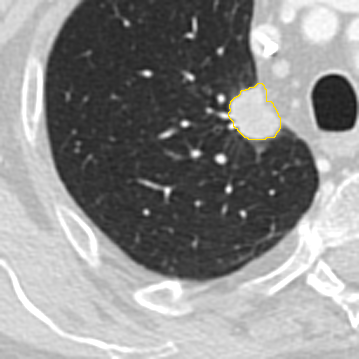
CT of the chest, transverse slice, magnified, lung window settings.
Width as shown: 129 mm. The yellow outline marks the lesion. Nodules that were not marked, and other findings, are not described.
There is a solid nodule in the lung, against the mediastinum or hilum, measuring about 1.9 x 1.8 cm.